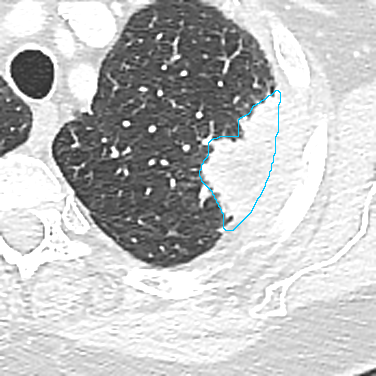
Thoracic CT, targeted axial image, lung window (level -600, width 1500 HU).
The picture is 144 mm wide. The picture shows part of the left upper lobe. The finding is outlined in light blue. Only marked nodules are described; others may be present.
- Findings: Solid mass in the left upper lobe, about 56 by 25 mm.